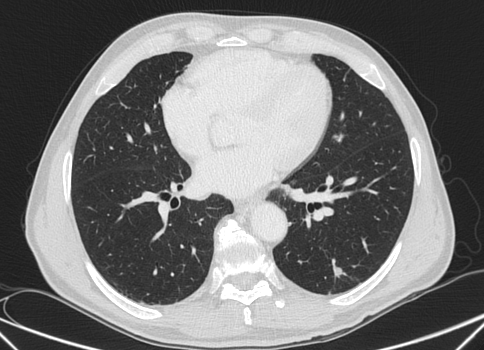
Thoracic CT, axial slice at the level of the lower lung zones, lung window.
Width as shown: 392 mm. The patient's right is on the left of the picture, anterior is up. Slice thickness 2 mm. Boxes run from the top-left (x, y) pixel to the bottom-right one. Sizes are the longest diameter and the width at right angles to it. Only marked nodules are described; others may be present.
Findings: A solid nodule is seen in the left lower zone, posterior; it measures about 0.7 x 0.7 cm on this slice. It lies within (335, 267) to (342, 275).